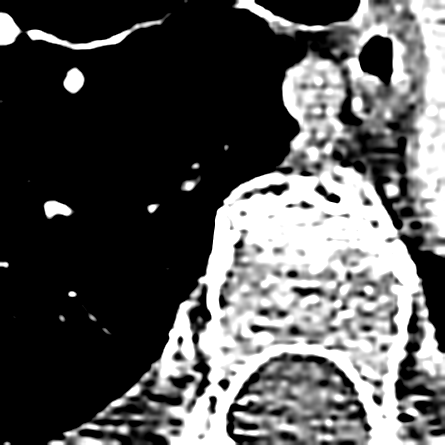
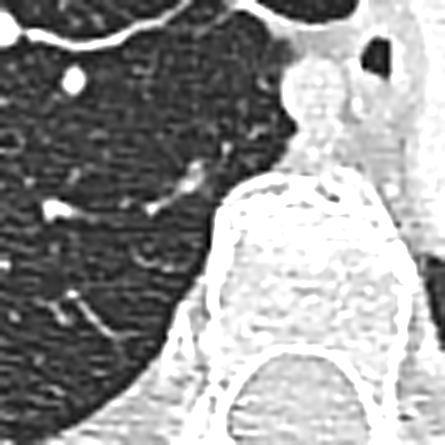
CT of the chest, transverse slice, magnified, shown in a soft-tissue window and a lung window.
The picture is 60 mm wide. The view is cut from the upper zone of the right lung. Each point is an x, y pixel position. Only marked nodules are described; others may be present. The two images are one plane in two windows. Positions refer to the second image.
Findings: Lung nodule in the upper zone of the right lung, about 5 x 3 mm. It lies at (197, 178).
Summary: Right upper lung: lung nodule, mean diameter 4 mm.